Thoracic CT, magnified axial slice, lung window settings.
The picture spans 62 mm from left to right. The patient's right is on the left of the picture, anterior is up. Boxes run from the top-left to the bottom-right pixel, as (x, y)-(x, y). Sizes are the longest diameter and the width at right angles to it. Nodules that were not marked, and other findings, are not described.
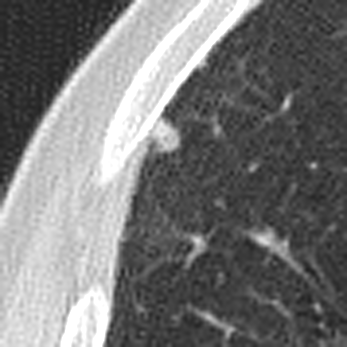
{"findings": "A solid nodule is seen in the lung; it measures about 0.6 x 0.5 cm on this slice.", "position": "It lies within (152, 121)-(178, 151)."}